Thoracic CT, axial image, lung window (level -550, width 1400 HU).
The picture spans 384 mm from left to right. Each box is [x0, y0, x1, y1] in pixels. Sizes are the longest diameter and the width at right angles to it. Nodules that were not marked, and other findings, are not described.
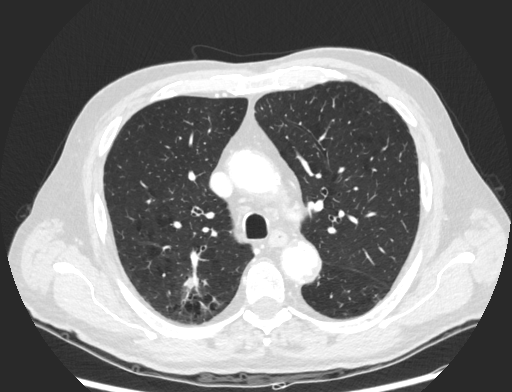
Description: A solid lung nodule is seen in the right upper zone, posteriorly, away from the chest wall; it measures about 13 by 8 mm on this slice. Its bounding box is [184, 277, 199, 288].